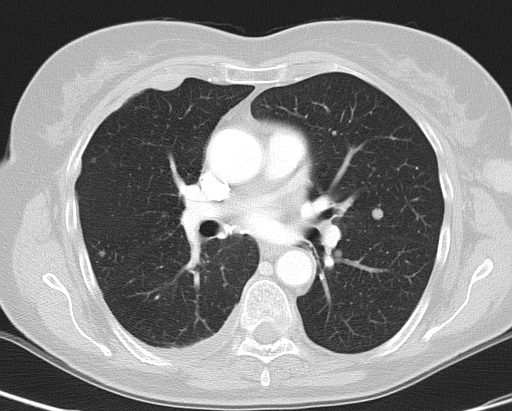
CT of the chest, contrast-enhanced, axial slice, lung window (level -450, width 1500 HU).
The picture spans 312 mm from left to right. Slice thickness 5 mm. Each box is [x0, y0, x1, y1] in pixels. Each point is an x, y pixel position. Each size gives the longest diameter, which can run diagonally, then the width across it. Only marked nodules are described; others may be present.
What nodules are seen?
This slice shows six pulmonary nodules. (1) Nodule, 0.5 x 0.4 cm, in the right mid lung, peripheral, at (93, 159). (2) 0.5 x 0.4 cm nodule in the mid zone of the right lung, subpleural, within [99, 250, 107, 257]. (3) 2.5 x 0.9 cm solid lesion in the right lung, anterior, within [147, 77, 186, 92]. (4) 0.4 x 0.4 cm nodule in the mid zone of the left lung, anterior, away from the chest wall, within [331, 130, 337, 135]. (5) Nodule, 0.6 x 0.5 cm, in the left mid lung, within [333, 249, 341, 257]. (6) Nodule, 0.8 x 0.7 cm, in the left mid lung, surrounded by aerated lung, within [371, 209, 383, 220].